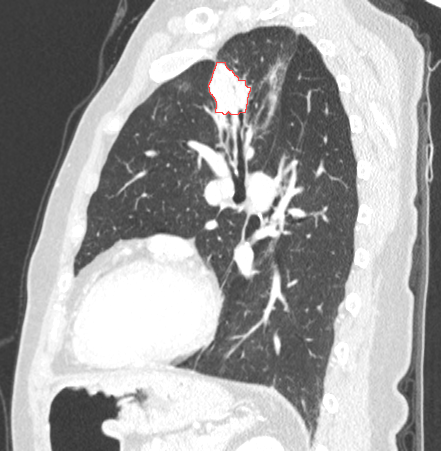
Thoracic CT, contrast-enhanced, sagittal reconstruction, lung window.
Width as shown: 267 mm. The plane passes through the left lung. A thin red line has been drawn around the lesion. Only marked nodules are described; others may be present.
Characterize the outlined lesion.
This plane shows a solid lung mass of about 34 x 24 mm in the left upper lobe.
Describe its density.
It is of uniform soft-tissue density and hides the vessels within it.